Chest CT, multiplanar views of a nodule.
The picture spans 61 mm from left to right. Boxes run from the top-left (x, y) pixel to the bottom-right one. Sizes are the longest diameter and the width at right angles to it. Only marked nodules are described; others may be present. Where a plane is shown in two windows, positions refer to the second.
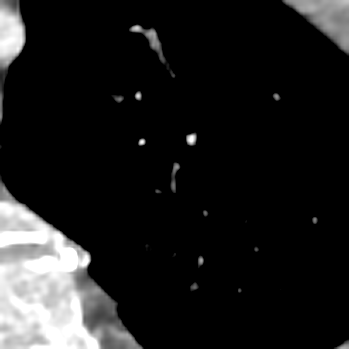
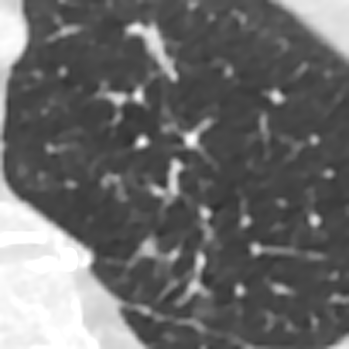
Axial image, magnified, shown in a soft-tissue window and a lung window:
A nodule is seen in the lung; it measures about 4 mm on this slice. It lies within (140, 236) to (160, 259).
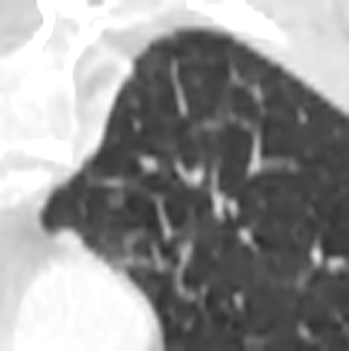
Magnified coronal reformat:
A nodule is seen in the lung; it measures about 4 mm on this plane. Its bounding box is (141, 158) to (159, 171).
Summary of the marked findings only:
Nodule in the lung. It measures 4 mm on its widest slice and 2 mm from top to bottom, volume about 24 mm³.